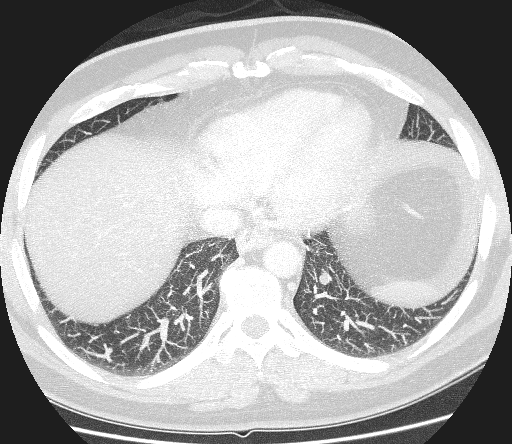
Chest CT with intravenous contrast, axial MIP over 10 mm, lung window settings.
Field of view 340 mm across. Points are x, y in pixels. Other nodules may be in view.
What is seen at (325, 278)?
Rounded solid lung nodule in the left lower lobe, about 9 mm.